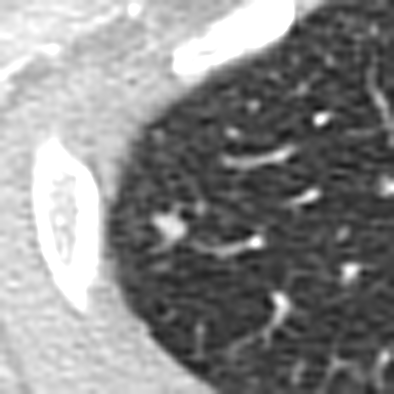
CT of the lungs, magnified axial slice, lung window settings.
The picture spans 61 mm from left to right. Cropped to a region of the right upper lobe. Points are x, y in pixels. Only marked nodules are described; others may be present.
- Findings: There is a lung nodule in the right upper lobe, measuring about 0.6 x 0.5 cm.
- Position: (174, 231).